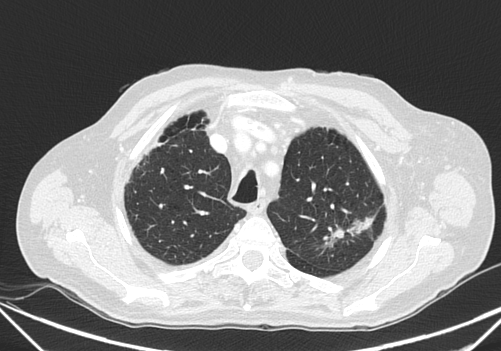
CT of the lungs, an overview slice, then enlarged views.
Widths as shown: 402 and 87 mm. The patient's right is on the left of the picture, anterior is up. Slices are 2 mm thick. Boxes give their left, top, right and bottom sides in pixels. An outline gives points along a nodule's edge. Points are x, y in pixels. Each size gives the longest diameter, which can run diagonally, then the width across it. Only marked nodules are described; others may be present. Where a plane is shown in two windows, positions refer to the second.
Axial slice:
This slice shows two pulmonary nodules. (1) Solid nodule, 0.9 x 0.8 cm, in the upper zone of the left lung, within left=334, top=229, right=344, bottom=238. (2) 2.0 x 1.0 cm nodule in the left upper zone, subpleural, outline (374, 218) (372, 220) (367, 217) (363, 222) (358, 221) (353, 224) (355, 228) (354, 232) (360, 233) (364, 229) (368, 228) (371, 225).
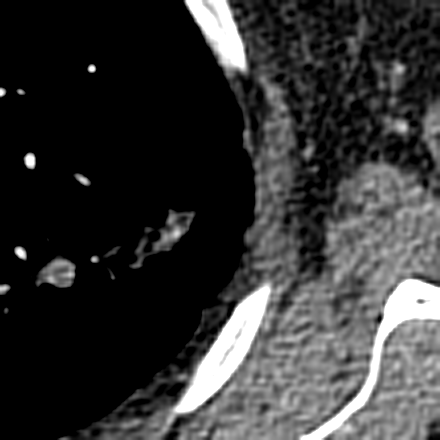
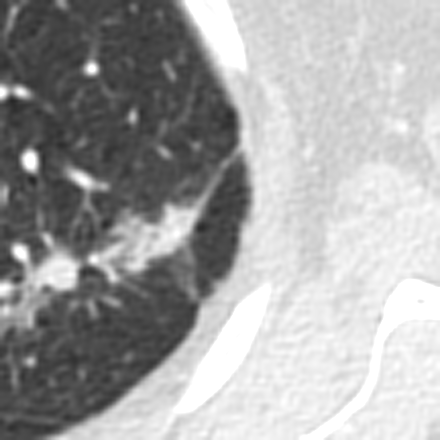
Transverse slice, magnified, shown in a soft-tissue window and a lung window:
There are two pulmonary nodules on this slice. (1) 1.0 x 0.8 cm solid nodule, within left=37, top=253, right=80, bottom=292. (2) 2.0 x 1.0 cm nodule, close to the pleura, outline (202, 210) (191, 214) (172, 205) (156, 224) (137, 220) (114, 235) (122, 250) (119, 267) (125, 272) (143, 272) (159, 257) (177, 251) (190, 238).
IMPRESSION: Two nodules are seen on these slices in the left lung.